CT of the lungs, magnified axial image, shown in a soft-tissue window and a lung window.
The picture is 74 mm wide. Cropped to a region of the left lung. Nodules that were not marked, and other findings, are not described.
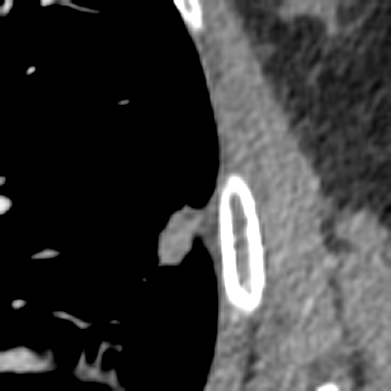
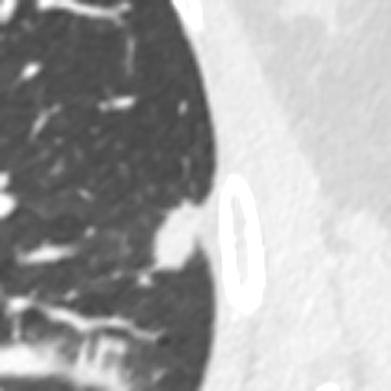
{"findings": "This slice shows an ovoid solid lung nodule of about 1.6 x 0.9 cm in the left lung, abutting the pleura.", "appearance": "It is dense throughout, with no ground-glass part.", "impression": "1.6 cm solid lung nodule in the left lung."}